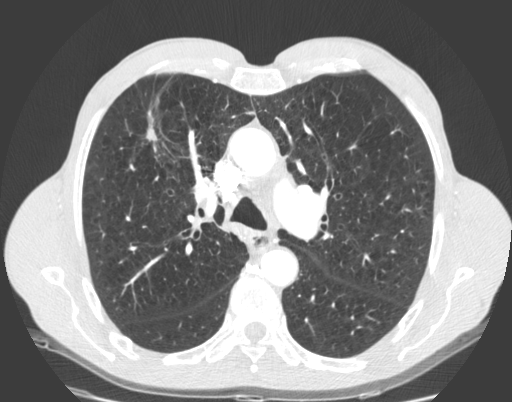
CT of the chest, contrast-enhanced, axial slice, lung window (level -600, width 1600 HU).
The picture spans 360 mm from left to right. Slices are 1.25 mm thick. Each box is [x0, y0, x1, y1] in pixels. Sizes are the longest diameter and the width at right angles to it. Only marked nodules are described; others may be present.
Findings: This slice shows a solid nodule of about 1.1 x 0.8 cm in the right upper lung, anterior, away from the chest wall. Location on the image: [146, 127, 157, 141].
IMPRESSION: 1.1 cm solid nodule in the right upper lung.